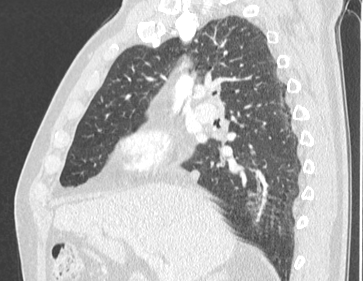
Thoracic CT with intravenous contrast, sagittal reformat, lung window settings.
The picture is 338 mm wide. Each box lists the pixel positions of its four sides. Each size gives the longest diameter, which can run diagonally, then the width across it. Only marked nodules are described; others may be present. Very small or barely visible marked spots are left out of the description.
- Findings: A rounded solid nodule is seen in the lower zone; it measures about 9 mm on this plane.
- Position: left=191, top=169, right=200, bottom=178.
- Impression: Lower lung: solid nodule, 9 mm.